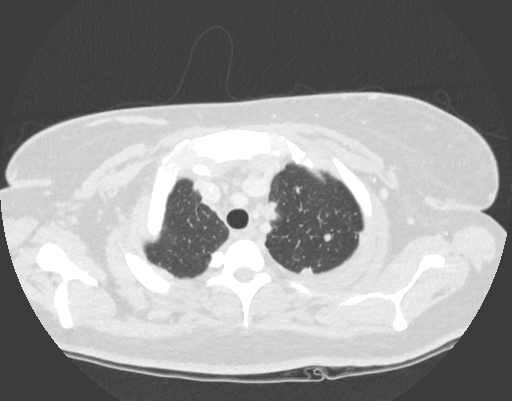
Thoracic CT with intravenous contrast, axial image, lung window.
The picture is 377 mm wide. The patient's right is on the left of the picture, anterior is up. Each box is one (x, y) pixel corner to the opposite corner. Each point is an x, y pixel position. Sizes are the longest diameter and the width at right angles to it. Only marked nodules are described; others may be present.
{"findings": "There are four pulmonary nodules on this slice. (1) 15 x 10 mm pulmonary nodule in the left apical lung, against the mediastinum or hilum, within (264, 203) to (277, 220). (2) 6 x 4 mm pulmonary nodule in the left apical lung, anteriorly, at (298, 191). (3) 9 x 5 mm pulmonary nodule in the left apical lung, posterior, within (300, 269) to (312, 275). (4) Pulmonary nodule, 7 x 5 mm, in the apical zone of the left lung, within (324, 234) to (331, 242).", "impression": "Multiple pulmonary nodules in the left lung, up to 15 mm here."}